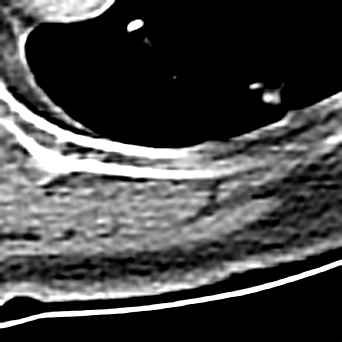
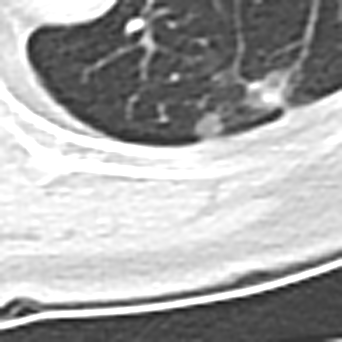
Thoracic CT, magnified axial image, mediastinal window, then lung window.
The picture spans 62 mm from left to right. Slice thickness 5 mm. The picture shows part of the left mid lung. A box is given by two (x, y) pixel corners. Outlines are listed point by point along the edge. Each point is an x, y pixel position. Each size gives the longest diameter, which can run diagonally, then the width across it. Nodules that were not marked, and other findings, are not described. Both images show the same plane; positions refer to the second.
This slice shows two pulmonary nodules. (1) Nodule, 6 by 4 mm, in the mid zone of the left lung, against the costal pleura, within (192, 112)-(222, 138). (2) Solid nodule, 12 by 8 mm, in the left lung, outline (299, 61) (258, 78) (242, 99) (265, 111) (284, 110).